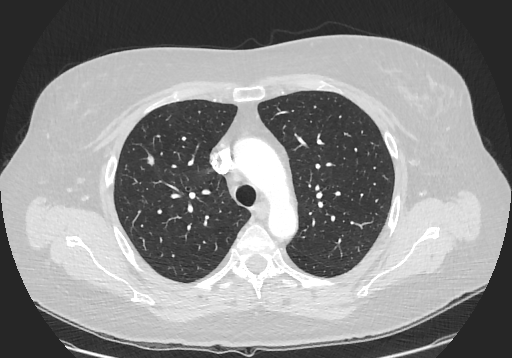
CT of the chest, contrast-enhanced, whole-chest slice followed by magnified views.
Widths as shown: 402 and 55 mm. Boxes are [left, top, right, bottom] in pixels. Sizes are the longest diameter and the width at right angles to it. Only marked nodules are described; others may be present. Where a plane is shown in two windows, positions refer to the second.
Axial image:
This slice shows an ovoid solid lung nodule of about 8 x 5 mm in the right upper lobe, away from the chest wall. Position: [148, 156, 154, 165].
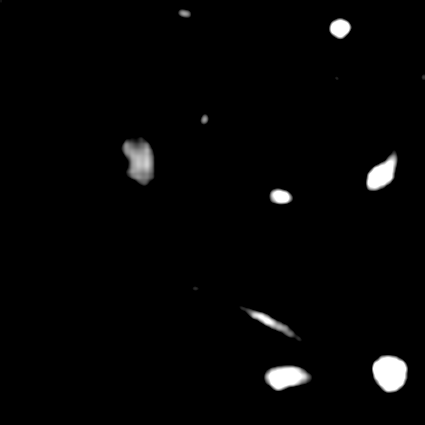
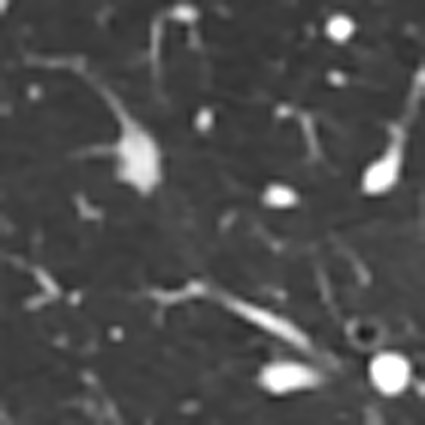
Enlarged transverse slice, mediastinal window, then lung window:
This slice shows an oval solid lung nodule of about 8 x 5 mm in the right upper lobe, away from the chest wall. It is dense throughout, with no ground-glass part. Location on the image: [121, 134, 163, 193].
Impression: Solid lung nodule in the right upper lobe. It is 8 x 5 mm at its widest and spans 5 mm craniocaudally.